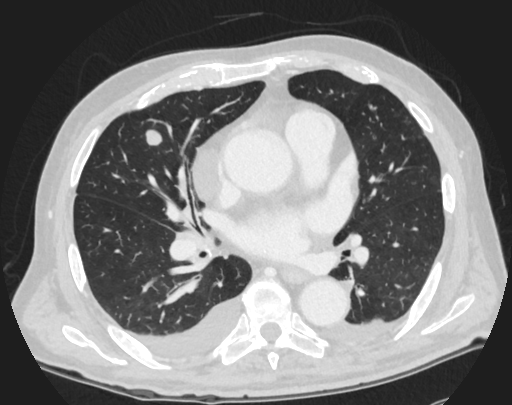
CT of the lungs with intravenous contrast, transverse slice, lung window.
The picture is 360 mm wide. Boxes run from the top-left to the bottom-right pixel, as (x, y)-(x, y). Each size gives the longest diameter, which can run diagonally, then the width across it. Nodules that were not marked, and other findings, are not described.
Findings: There is a solid nodule in the right lung, anteriorly, surrounded by aerated lung, measuring about 11 x 10 mm. Its bounding box is (147, 131)-(161, 145).
Summary: 11 mm solid nodule in the right lung.